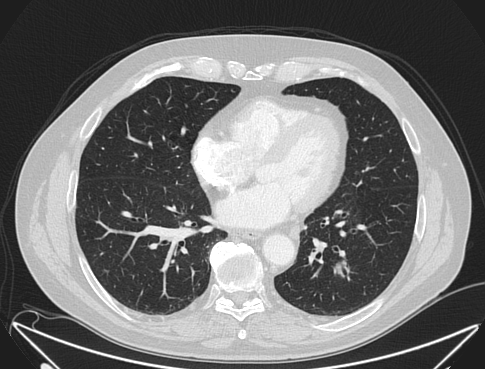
CT of the lungs, transverse slice, lung window (level -450, width 1500 HU).
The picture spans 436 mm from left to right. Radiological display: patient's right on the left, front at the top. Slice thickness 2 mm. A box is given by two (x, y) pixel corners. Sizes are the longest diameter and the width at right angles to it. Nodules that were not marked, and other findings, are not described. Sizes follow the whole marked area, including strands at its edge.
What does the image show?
A cluster of touching nodules or irregular nodule is seen in the lower zone of the left lung, posterior; it measures about 16 by 12 mm on this slice. It is larger on the slices above.
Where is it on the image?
Position: (336, 260)-(349, 277).